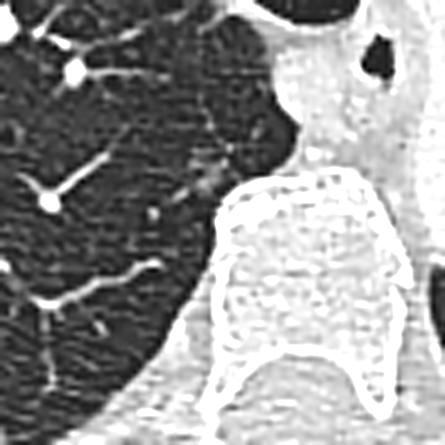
Chest CT, enlarged axial image, lung window.
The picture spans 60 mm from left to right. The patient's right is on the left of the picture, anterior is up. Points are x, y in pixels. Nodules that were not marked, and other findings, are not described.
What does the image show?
This slice shows a nodule of about 0.5 x 0.3 cm in the lung.
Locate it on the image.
Location on the image: (218, 176).